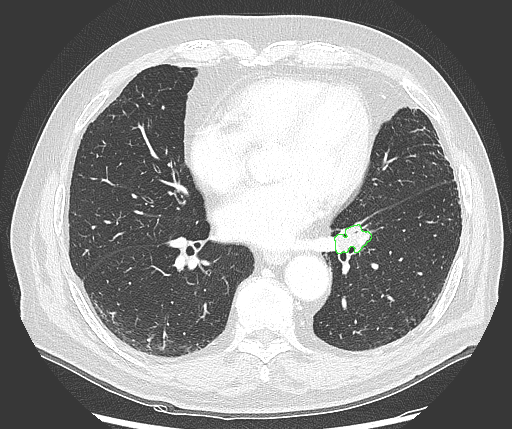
CT of the lungs, transverse slice, lung window.
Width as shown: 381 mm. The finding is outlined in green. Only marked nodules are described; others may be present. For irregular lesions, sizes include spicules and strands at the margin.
An irregular solid lung mass is seen in the left lung; it measures about 28 x 19 mm on this slice. It is of uniform soft-tissue density and hides the vessels within it.